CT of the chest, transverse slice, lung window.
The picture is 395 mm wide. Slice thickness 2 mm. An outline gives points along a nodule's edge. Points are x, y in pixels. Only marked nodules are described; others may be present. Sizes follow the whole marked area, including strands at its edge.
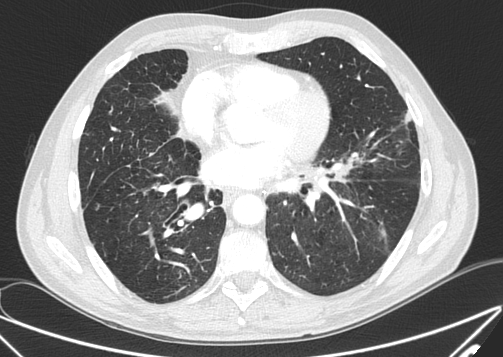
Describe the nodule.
This slice shows a solid nodule of about 23 by 12 mm in the left lung.
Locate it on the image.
Its edge follows (352, 158) (346, 166) (343, 166) (340, 170) (335, 172) (334, 180) (343, 183) (346, 181) (342, 178) (342, 176) (347, 174) (352, 168).